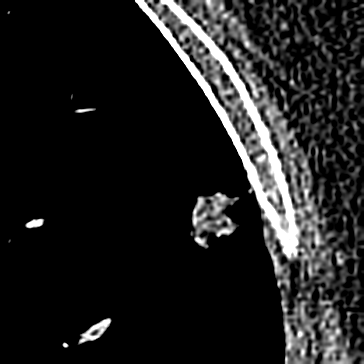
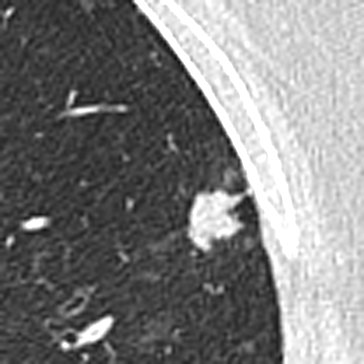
Thoracic CT, enlarged axial slice, mediastinal window, then lung window.
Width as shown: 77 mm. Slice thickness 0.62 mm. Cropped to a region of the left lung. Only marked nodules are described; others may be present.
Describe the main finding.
There is a solid pulmonary nodule in the left lung, measuring about 1.5 x 1.2 cm.